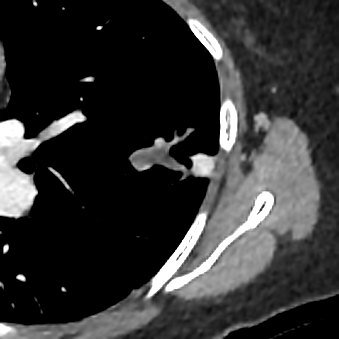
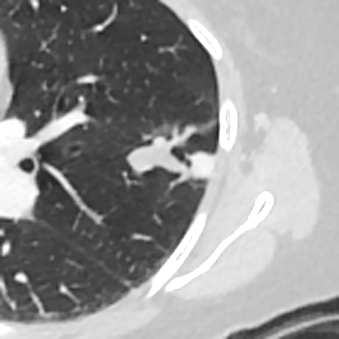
CT of the chest, enlarged axial slice, shown in a soft-tissue window and a lung window.
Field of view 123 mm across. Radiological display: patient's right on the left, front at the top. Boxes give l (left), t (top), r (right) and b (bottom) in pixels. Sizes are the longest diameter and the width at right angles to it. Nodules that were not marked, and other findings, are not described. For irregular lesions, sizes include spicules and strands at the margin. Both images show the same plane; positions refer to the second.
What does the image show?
An irregular solid mass is seen in the lung, against the costal pleura; it measures about 32 by 20 mm on this slice.
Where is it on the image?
It lies within l=127, t=130, r=214, b=179.